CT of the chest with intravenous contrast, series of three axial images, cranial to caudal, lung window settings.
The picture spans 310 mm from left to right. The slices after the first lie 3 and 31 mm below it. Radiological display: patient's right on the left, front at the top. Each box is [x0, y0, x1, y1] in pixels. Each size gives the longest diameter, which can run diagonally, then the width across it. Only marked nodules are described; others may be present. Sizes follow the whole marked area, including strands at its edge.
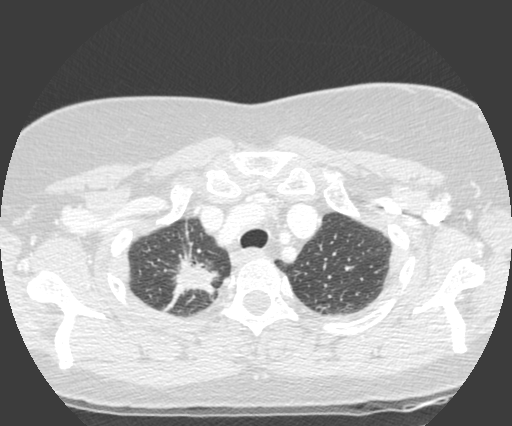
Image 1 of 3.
A solid mass is seen in the right upper lobe; it measures about 28 by 26 mm on this slice. It is dense throughout, with no ground-glass part. Location on the image: [174, 260, 216, 293].
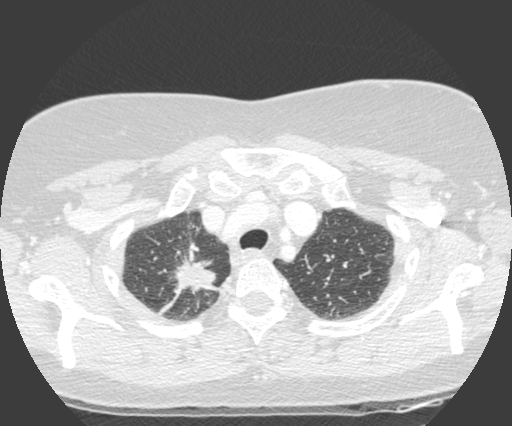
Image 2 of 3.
At this level it is about 29 by 24 mm. Its bounding box is [174, 262, 218, 299].
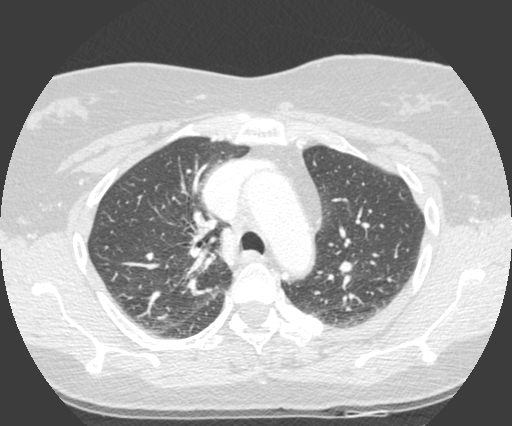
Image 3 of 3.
No nodule is marked on this slice.
Conclusion: Solid mass in the right upper lobe, up to 29 mm on these images.